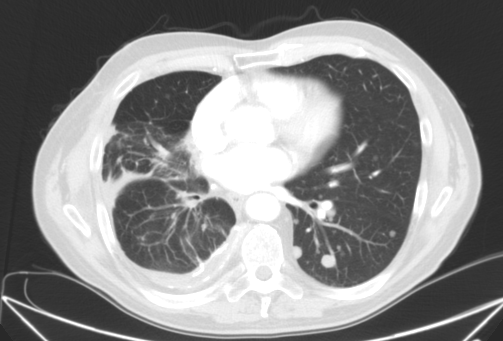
Thoracic CT, contrast-enhanced, six axial slices from top to bottom, lung window.
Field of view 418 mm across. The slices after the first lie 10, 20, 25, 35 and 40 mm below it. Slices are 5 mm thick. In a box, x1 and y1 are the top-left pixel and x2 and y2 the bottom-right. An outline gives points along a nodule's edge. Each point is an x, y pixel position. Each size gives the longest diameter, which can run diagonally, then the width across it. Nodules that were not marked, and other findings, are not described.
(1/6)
At least six nodules are seen on this slice. (1) Nodule, 4 mm, in the left mid lung, at (296, 221). (2) Nodule, 12 x 9 mm, in the mid zone of the left lung, posteriorly, against the mediastinum or hilum, within x1=292 y1=245 x2=302 y2=259. (3) 13 x 11 mm solid nodule in the left lung, posteriorly, outline 324,256 321,260 324,267 333,267 336,261 334,257 331,255. (4) Irregular nodule or cluster of touching nodules, 9 x 4 mm, in the left mid zone, posterior, outline 338,246 337,249 341,253 341,256 342,256 344,253 339,251 340,247. (5) 6 mm nodule in the left mid lung, surrounded by aerated lung, at (375, 157). (6) Nodule, 6 mm, in the left mid zone, posteriorly, close to the pleura, within x1=389 y1=229 x2=395 y2=236.
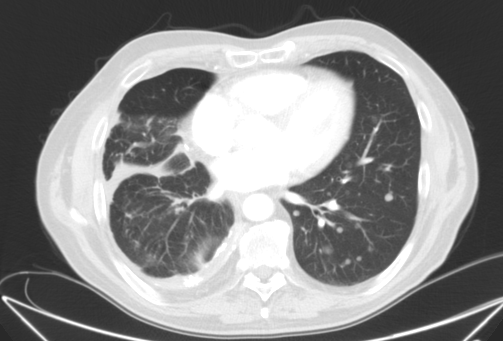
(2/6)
This slice shows eight pulmonary nodules. (1) Nodule, 7 x 5 mm, in the left mid zone, within x1=293 y1=211 x2=300 y2=216. (2) Nodule, 8 mm, in the left lung, posteriorly, within x1=324 y1=247 x2=332 y2=254. (3) Nodule, 7 mm, in the left lung, posteriorly, away from the chest wall, within x1=336 y1=227 x2=343 y2=234. (4) Nodule, 6 mm, in the left lung, posterior, away from the chest wall, within x1=345 y1=258 x2=351 y2=264. (5) 5 mm nodule in the left lung, posterior, surrounded by aerated lung, at (357, 227). (6) 6 x 4 mm nodule in the left lung, posteriorly, surrounded by aerated lung, within x1=356 y1=256 x2=362 y2=260. (7) 6 x 4 mm nodule in the mid zone of the left lung, posterior, away from the chest wall, at (370, 247). (8) Nodule, 10 x 8 mm, in the left lung, away from the chest wall, within x1=385 y1=192 x2=393 y2=202.
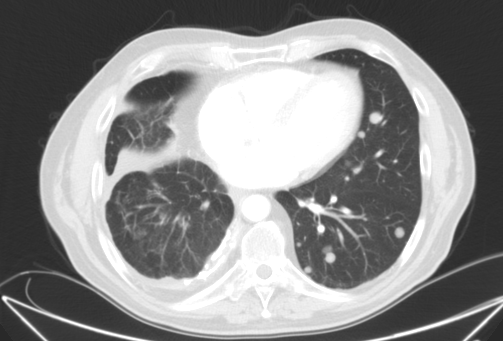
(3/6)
There are eight pulmonary nodules on this slice. (1) 5 mm nodule in the left lung, posterior, at (298, 244). (2) 8 mm nodule in the left lung, posterior, within x1=304 y1=265 x2=312 y2=274. (3) 16 x 10 mm nodule in the left lung, posteriorly, surrounded by aerated lung, within x1=324 y1=245 x2=335 y2=263. (4) 5 mm nodule in the left lung, surrounded by aerated lung, at (347, 179). (5) 6 mm nodule in the left lung, at (347, 163). (6) Nodule, 8 mm, in the left lung, within x1=358 y1=130 x2=365 y2=138. (7) Solid nodule, 12 x 11 mm, in the left lung, anterior, surrounded by aerated lung, within x1=369 y1=111 x2=381 y2=124. (8) 10 x 9 mm nodule in the left lung, posteriorly, close to the pleura, within x1=394 y1=227 x2=403 y2=237.
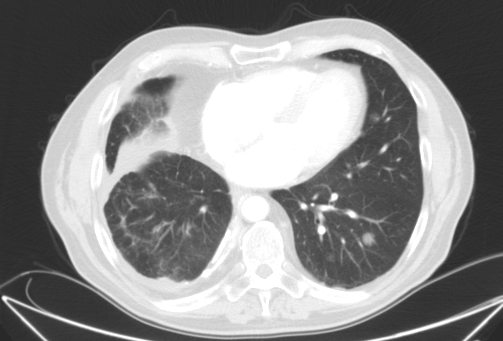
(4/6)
This slice shows two pulmonary nodules. (1) Nodule, 8 mm, in the right lung, away from the chest wall, within x1=200 y1=206 x2=207 y2=214. (2) Nodule, 13 x 12 mm, in the left lower lung, posterior, away from the chest wall, within x1=362 y1=233 x2=375 y2=246.
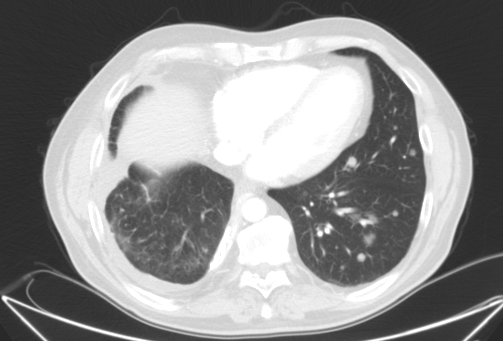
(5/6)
Seven nodules are seen on this slice. (1) 5 mm nodule in the lower zone of the left lung, posteriorly, at (341, 267). (2) 12 x 9 mm nodule in the lower zone of the left lung, within x1=347 y1=155 x2=357 y2=168. (3) 8 x 6 mm nodule in the left lower lung, posteriorly, away from the chest wall, within x1=358 y1=253 x2=365 y2=262. (4) Nodule, 10 x 9 mm, in the left lower zone, posteriorly, within x1=364 y1=235 x2=375 y2=246. (5) Nodule, 5 mm, in the left lower lung, surrounded by aerated lung, at (394, 127). (6) 5 mm nodule in the left lower zone, surrounded by aerated lung, within x1=392 y1=210 x2=398 y2=216. (7) Nodule, 8 mm, in the left lower zone, peripheral, within x1=409 y1=148 x2=417 y2=157.
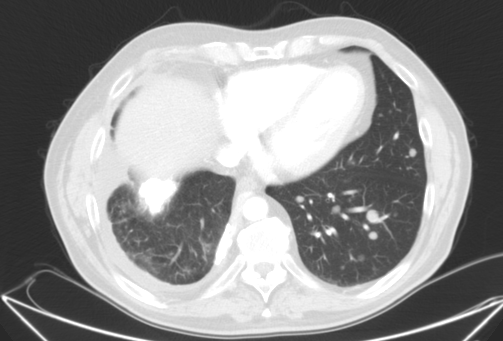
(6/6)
This slice shows at least seven nodules. (1) Nodule, 8 mm, in the left lower zone, surrounded by aerated lung, within x1=296 y1=196 x2=303 y2=203. (2) 8 x 6 mm nodule in the left lower zone, away from the chest wall, within x1=331 y1=206 x2=340 y2=213. (3) Nodule, 5 mm, in the left lower zone, posteriorly, at (342, 268). (4) Nodule, 6 mm, in the lower zone of the left lung, posterior, surrounded by aerated lung, within x1=358 y1=254 x2=364 y2=260. (5) 11 x 9 mm nodule in the lower zone of the left lung, away from the chest wall, within x1=368 y1=210 x2=377 y2=222. (6) 8 x 6 mm nodule in the left lower zone, posterior, within x1=369 y1=233 x2=378 y2=238. (7) 12 x 8 mm irregular nodule or cluster of touching nodules in the lower zone of the left lung, subpleural, within x1=405 y1=149 x2=417 y2=159.
Conclusion: These slices show multiple nodules in both lungs.